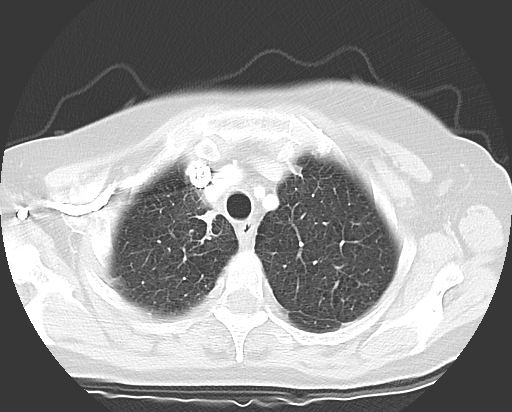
Thoracic CT, contrast-enhanced, axial image, lung window (level -600, width 1500 HU).
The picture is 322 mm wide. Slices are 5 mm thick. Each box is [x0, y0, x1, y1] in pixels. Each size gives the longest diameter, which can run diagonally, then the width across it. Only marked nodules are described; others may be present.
This slice shows a solid lesion of about 14 x 9 mm in the right upper lobe, abutting the mediastinal or hilar structures. It is of uniform soft-tissue density and hides the vessels within it. Position: [201, 211, 217, 231].